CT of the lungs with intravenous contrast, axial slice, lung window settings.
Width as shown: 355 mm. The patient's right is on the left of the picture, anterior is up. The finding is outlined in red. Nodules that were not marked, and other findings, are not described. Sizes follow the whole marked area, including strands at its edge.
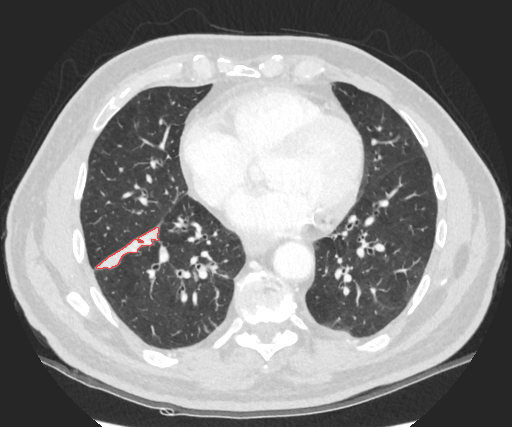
- Findings: Elongated, band-like lesion in the lower zone of the right lung, about 5.0 x 0.9 cm.